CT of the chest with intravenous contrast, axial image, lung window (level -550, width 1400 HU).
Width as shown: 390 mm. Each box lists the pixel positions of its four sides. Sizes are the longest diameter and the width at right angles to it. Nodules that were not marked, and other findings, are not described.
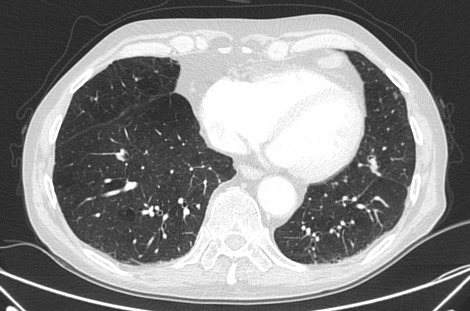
There are three pulmonary nodules on this slice. (1) 0.8 x 0.5 cm pulmonary nodule in the lower zone of the right lung, within left=117, top=154, right=124, bottom=161. (2) 0.7 x 0.1 cm pulmonary nodule in the left lower zone, within left=342, top=161, right=349, bottom=161. (3) Solid pulmonary nodule, 1.2 x 0.8 cm, in the left lower lobe, surrounded by aerated lung, within left=370, top=162, right=380, bottom=175.